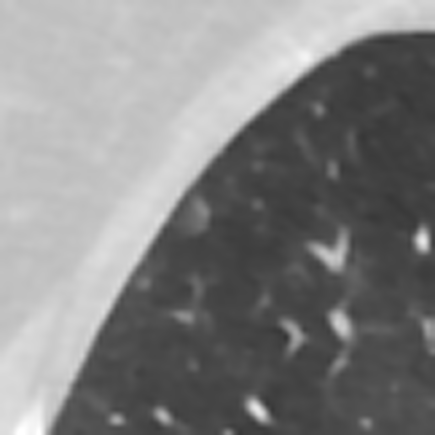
CT of the chest, magnified axial slice, lung window (level -500, width 1500 HU).
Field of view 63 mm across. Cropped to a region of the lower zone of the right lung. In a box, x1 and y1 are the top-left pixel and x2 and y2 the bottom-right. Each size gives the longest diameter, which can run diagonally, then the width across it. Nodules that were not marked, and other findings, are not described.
- Findings: Nodule in the right lower lung, about 6 by 3 mm.
- Position: It lies within x1=188 y1=199 x2=208 y2=235.